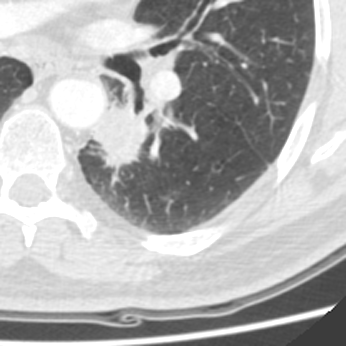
Thoracic CT, axial slice, magnified, lung window (level -600, width 1600 HU).
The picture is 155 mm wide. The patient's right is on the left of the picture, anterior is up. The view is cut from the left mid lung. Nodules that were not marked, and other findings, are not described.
There is a solid mass in the mid zone of the left lung, against the mediastinum or hilum, measuring about 2.7 x 2.2 cm. It is dense throughout, with no ground-glass part.